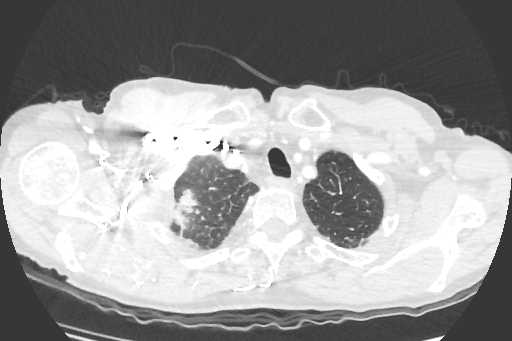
Thoracic CT with intravenous contrast, series of six axial images, cranial to caudal, lung window settings.
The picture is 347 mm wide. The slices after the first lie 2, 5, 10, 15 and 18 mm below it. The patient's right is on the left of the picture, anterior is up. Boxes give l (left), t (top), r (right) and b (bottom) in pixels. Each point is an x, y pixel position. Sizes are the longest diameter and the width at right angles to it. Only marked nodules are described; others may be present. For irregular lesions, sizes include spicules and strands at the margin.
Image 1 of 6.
Solid pulmonary nodule in the right upper lobe, about 1.6 x 1.2 cm. Its bounding box is l=177, t=190, r=196, b=212.
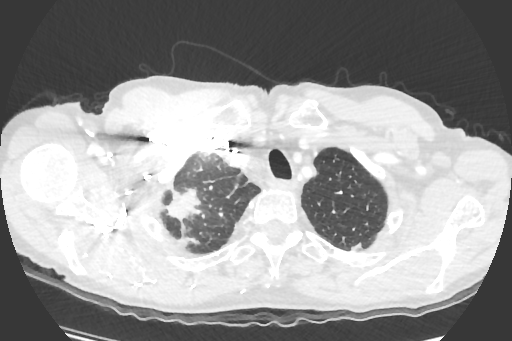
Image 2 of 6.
Solid pulmonary nodule in the right upper lobe, about 2.2 x 1.8 cm. It is dense throughout, with no ground-glass part. It lies within l=169, t=189, r=197, b=219.
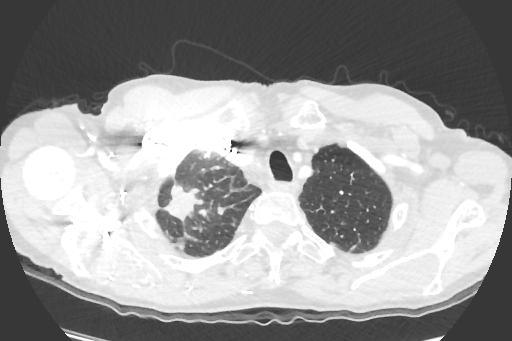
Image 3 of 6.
This slice shows an irregular nodule or cluster of touching nodules of about 2.4 x 2.2 cm in the right upper lobe. Its bounding box is l=165, t=185, r=196, b=219.
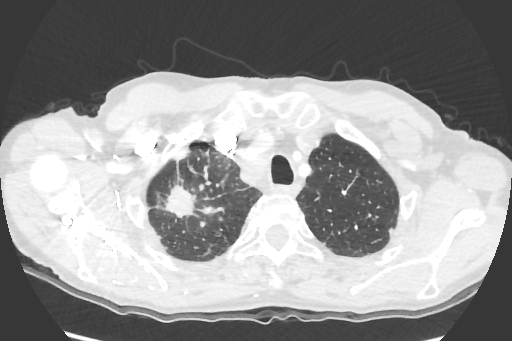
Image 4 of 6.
This slice shows two pulmonary nodules. (1) 2.1 x 2.0 cm solid pulmonary nodule in the right upper lobe, within l=165, t=187, r=193, b=217. (2) 1.4 x 0.7 cm solid pulmonary nodule in the right upper lobe, anteriorly, within l=171, t=147, r=189, b=161.
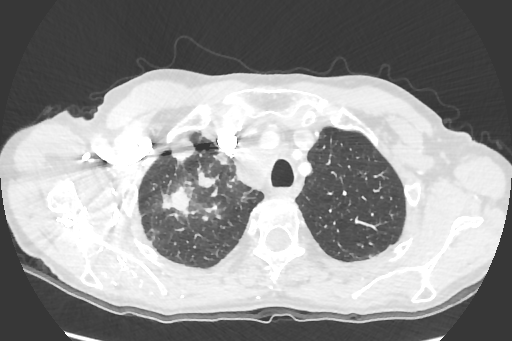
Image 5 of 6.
This slice shows three pulmonary nodules. (1) 1.8 x 1.5 cm solid pulmonary nodule in the right upper lobe, within l=164, t=189, r=188, b=210. (2) Solid pulmonary nodule, 1.6 x 1.3 cm, in the right upper lobe, anteriorly, in contact with the chest wall pleura, within l=171, t=140, r=194, b=160. (3) Pulmonary nodule, 1.1 x 0.7 cm, in the right upper lung, anteriorly, abutting the mediastinal or hilar structures, within l=214, t=153, r=227, b=164.
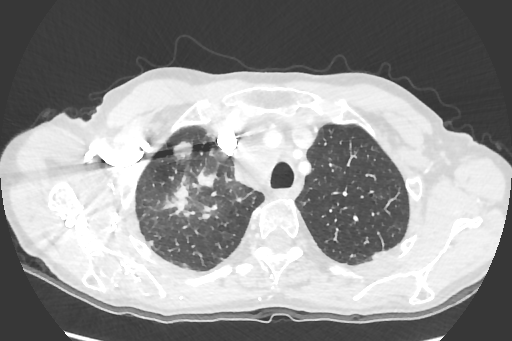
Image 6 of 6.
This slice shows three pulmonary nodules. (1) Pulmonary nodule, 0.4 x 0.3 cm, in the right upper zone, posteriorly, at (150, 243). (2) Solid pulmonary nodule, 1.8 x 1.1 cm, in the right upper lobe, within l=171, t=185, r=187, b=210. (3) 1.3 x 1.1 cm solid pulmonary nodule in the right upper lobe, anteriorly, within l=174, t=143, r=191, b=158.
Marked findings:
Multiple pulmonary nodules in the right lung.